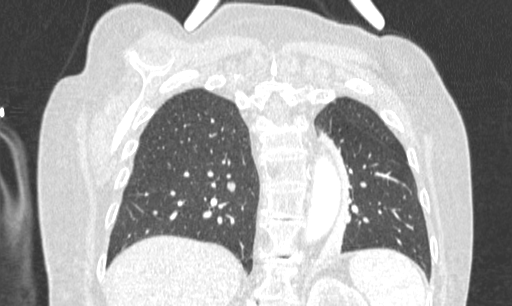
Chest CT with intravenous contrast, coronal reformatted image, lung window.
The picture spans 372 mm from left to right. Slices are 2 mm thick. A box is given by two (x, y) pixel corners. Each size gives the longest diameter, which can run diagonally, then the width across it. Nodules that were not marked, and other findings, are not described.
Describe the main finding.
A solid nodule is seen in the right lower lobe; it measures about 8 mm on this plane.
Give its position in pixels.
It lies within (228, 182)-(235, 192).